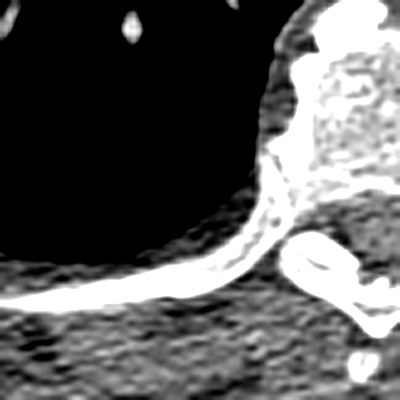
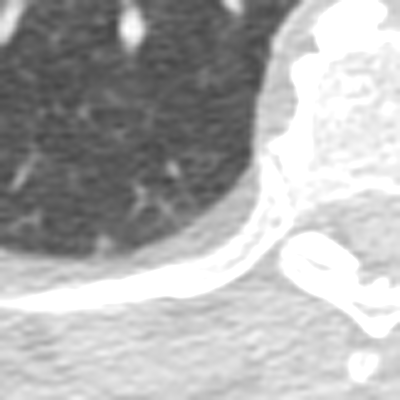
CT of the lungs, multiplanar views of a pulmonary nodule.
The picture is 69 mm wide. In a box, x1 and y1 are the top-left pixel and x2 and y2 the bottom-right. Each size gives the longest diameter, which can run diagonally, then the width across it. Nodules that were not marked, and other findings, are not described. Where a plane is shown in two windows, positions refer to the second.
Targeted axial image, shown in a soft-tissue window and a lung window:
A pulmonary nodule is seen in the lung, against the costal pleura; it measures about 5 mm on this slice. Position: x1=94 y1=232 x2=115 y2=256.
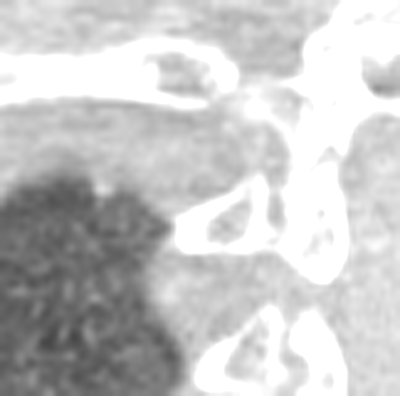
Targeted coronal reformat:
A pulmonary nodule is seen; it measures about 5 mm on this plane. Position: x1=92 y1=173 x2=119 y2=201.
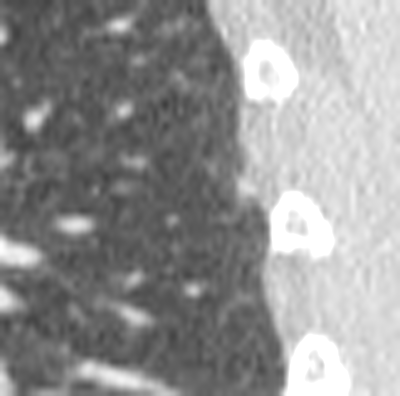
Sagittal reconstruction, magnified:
There is a pulmonary nodule, measuring about 5 mm. Location on the image: x1=236 y1=173 x2=255 y2=201.
Conclusion: Pulmonary nodule. It has a volume of about 59 mm³ and a craniocaudal extent of 5 mm.